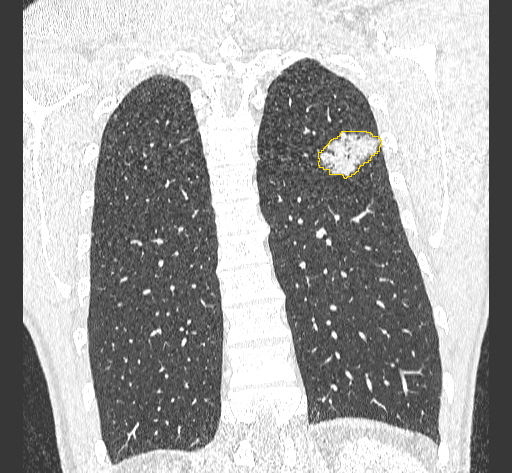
CT of the chest, coronal reformatted image, lung window settings.
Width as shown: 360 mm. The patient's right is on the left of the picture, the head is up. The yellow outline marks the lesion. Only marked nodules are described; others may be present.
There is an oval mass in the left upper lung, measuring about 46 x 31 mm.